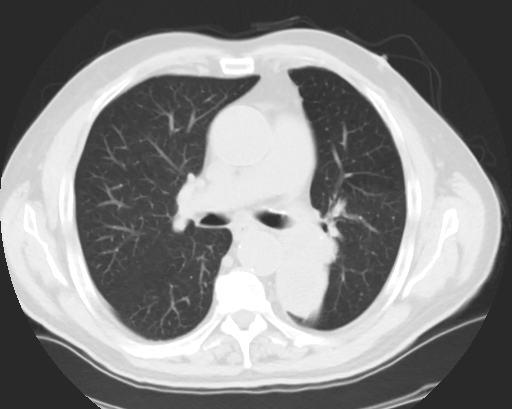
CT of the chest, axial slice, lung window (level -550, width 1400 HU).
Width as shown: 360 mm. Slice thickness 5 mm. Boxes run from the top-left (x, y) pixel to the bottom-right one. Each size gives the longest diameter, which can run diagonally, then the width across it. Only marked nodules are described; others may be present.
- Findings: A solid mass is seen in the left lung, posterior; it measures about 69 x 46 mm on this slice.
- Position: (275, 222) to (336, 319).
- Impression: 69 mm solid mass in the left lung.